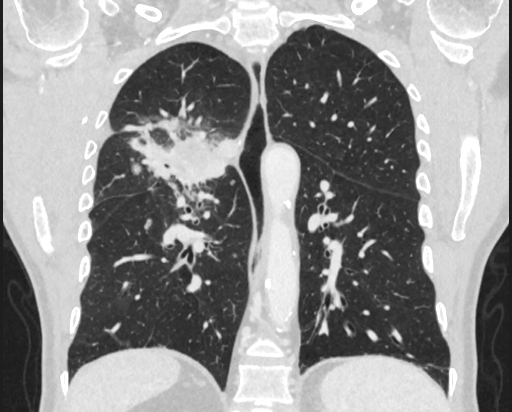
CT of the lungs with intravenous contrast, coronal reformat, lung window (level -450, width 1500 HU).
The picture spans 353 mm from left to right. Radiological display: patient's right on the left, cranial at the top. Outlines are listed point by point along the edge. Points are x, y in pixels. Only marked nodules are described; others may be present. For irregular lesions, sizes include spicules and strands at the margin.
Findings: There is a group of merging nodules or irregular mass in the upper zone of the right lung, measuring about 75 by 41 mm. Its outline runs through 124,129 138,134 130,142 132,148 146,154 160,176 171,172 183,182 198,182 223,173 226,155 217,154 199,132 182,133 178,119.